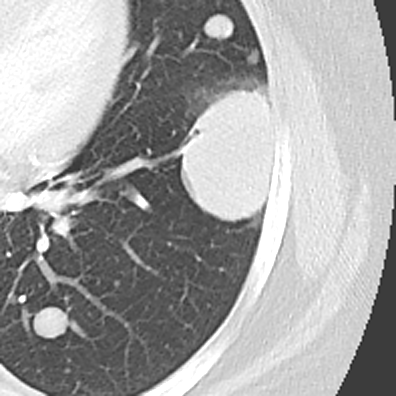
CT of the lungs, targeted transverse slice, lung window.
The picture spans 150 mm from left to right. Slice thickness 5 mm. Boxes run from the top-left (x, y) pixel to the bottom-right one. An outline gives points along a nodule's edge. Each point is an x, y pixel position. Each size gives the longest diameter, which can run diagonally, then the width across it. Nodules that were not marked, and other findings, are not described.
Findings: Four lesions are seen on this slice. (1) 15 x 11 mm nodule, surrounded by aerated lung, outline 65,312 61,310 38,312 32,319 32,332 41,339 54,337 65,328 67,322. (2) Nodule, 12 x 10 mm, subpleural, outline 205,21 205,28 211,37 228,37 234,33 233,23 221,14 216,14. (3) 52 x 36 mm solid mass, abutting the pleura, outline 256,90 243,93 203,115 193,127 187,143 187,183 201,206 216,220 252,222 262,216 268,206 274,176 276,133 270,107. (4) 8 x 4 mm nodule, against the costal pleura, within (249, 46) to (260, 67).
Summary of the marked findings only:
Four pulmonary lesions, the largest 52 mm on this slice.